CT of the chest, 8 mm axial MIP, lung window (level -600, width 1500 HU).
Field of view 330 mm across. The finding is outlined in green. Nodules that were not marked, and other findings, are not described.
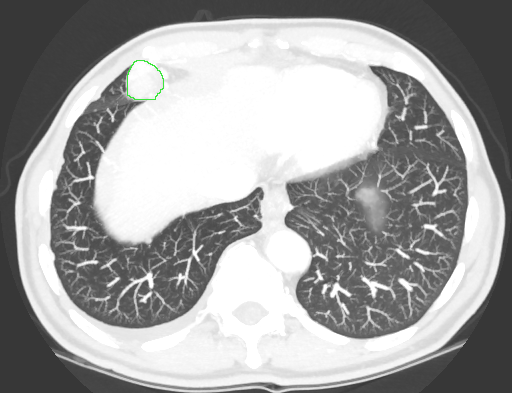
Description: This projection shows a solid nodule of about 27 x 24 mm in the lower zone of the right lung, anteriorly.
Summary: 27 mm solid nodule in the right lower lung.